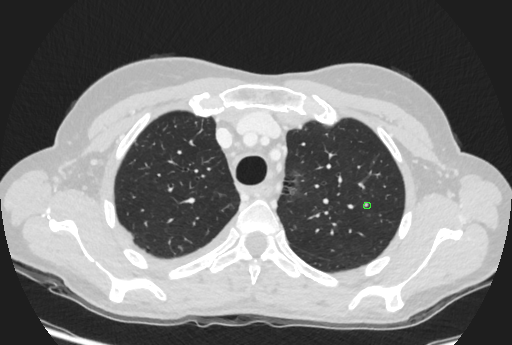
Chest CT with intravenous contrast, axial slice, lung window settings.
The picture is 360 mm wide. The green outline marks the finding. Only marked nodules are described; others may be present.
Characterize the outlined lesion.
Nodule in the upper zone of the left lung, away from the chest wall, about 4 mm.